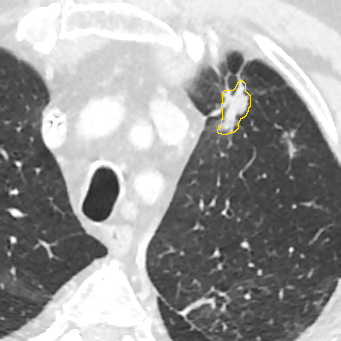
CT of the lungs, magnified axial image, lung window (level -550, width 1400 HU).
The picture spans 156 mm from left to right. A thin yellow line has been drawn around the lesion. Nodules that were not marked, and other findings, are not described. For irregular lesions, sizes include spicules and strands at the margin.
FINDINGS: This slice shows a solid nodule of about 2.5 x 1.2 cm in the lung.